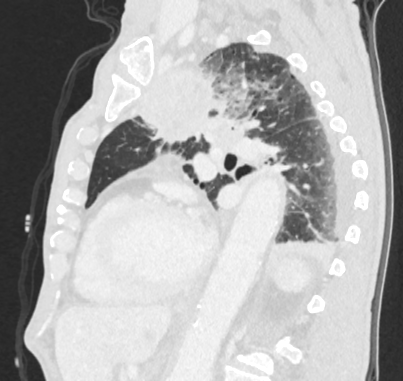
Chest CT with intravenous contrast, sagittal reconstruction, lung window (level -500, width 1500 HU).
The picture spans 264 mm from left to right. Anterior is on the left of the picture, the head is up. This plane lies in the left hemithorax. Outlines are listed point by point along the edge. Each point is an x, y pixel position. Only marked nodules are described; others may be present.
- Findings: This plane shows a solid mass of about 5.5 x 4.7 cm in the left lung, anterior.
- Position: Its outline runs through (140, 104) (145, 120) (159, 129) (158, 135) (185, 138) (222, 123) (206, 118) (207, 110) (216, 104) (210, 101) (212, 81) (199, 72) (163, 73).
- Impression: Left lung: solid mass, 5.5 cm.